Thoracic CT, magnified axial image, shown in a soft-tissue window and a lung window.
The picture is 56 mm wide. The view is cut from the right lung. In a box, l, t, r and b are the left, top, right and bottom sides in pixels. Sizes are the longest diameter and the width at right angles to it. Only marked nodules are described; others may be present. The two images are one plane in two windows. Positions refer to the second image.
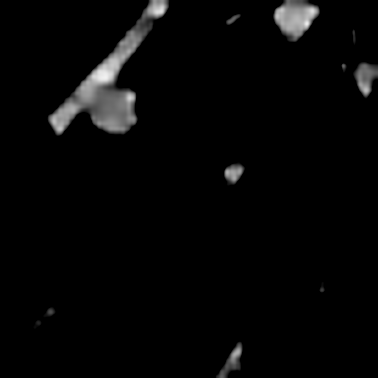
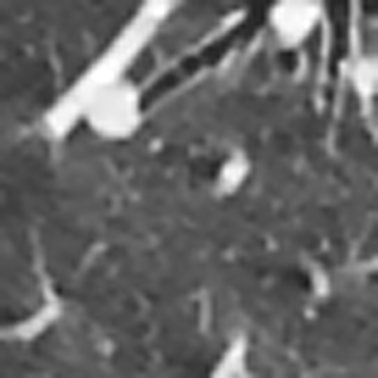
Findings: This slice shows a solid nodule of about 0.8 x 0.6 cm in the right lung, surrounded by aerated lung. It is of uniform soft-tissue density and hides the vessels within it. Location on the image: l=91, t=95, r=138, b=138.
IMPRESSION: Right lung: solid nodule, 0.7 cm in average diameter.